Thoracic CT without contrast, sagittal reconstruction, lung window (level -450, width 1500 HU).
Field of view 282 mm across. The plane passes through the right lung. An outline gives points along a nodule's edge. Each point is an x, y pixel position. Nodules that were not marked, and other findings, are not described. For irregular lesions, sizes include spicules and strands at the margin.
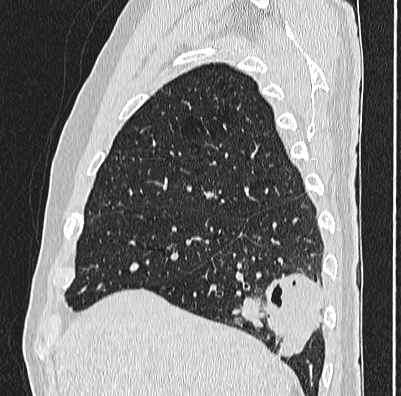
There is a solid mass in the right lower lobe, posteriorly, measuring about 6.2 x 5.6 cm. Its edge follows (304, 273) (275, 279) (266, 292) (267, 305) (242, 309) (243, 318) (263, 329) (261, 320) (267, 316) (271, 334) (281, 339) (278, 356) (301, 352) (320, 325) (322, 288).